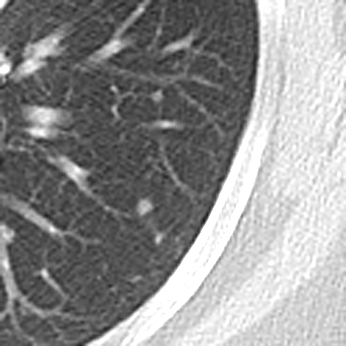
CT of the chest, enlarged transverse slice, lung window (level -550, width 1400 HU).
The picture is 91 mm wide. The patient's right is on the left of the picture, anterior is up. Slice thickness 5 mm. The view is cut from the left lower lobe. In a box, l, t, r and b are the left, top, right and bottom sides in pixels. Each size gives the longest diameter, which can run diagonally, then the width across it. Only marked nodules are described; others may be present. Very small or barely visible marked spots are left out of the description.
This slice shows at least three nodules. (1) 5 mm nodule in the left lung, within l=137, t=201, r=155, b=218. (2) Nodule, 4 mm, in the left lung, surrounded by aerated lung, within l=152, t=92, r=166, b=102. (3) 4 x 2 mm nodule in the left lower lobe, within l=153, t=234, r=166, b=246.